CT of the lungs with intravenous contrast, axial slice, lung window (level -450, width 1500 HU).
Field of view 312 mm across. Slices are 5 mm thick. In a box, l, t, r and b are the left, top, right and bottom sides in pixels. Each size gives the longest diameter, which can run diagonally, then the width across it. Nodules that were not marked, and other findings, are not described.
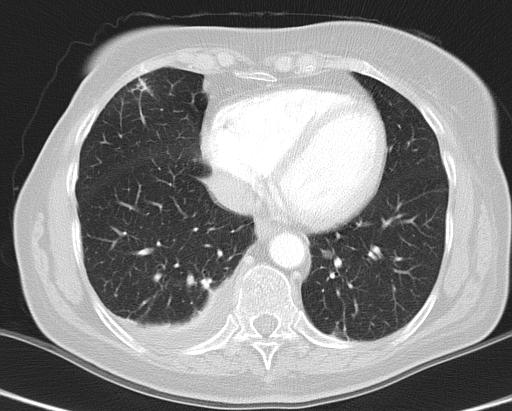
- Findings: This slice shows a nodule of about 9 x 7 mm in the left lower lung.
- Position: Its bounding box is l=321, t=250, r=333, b=259.
- Impression: 9 mm nodule in the left lower lung.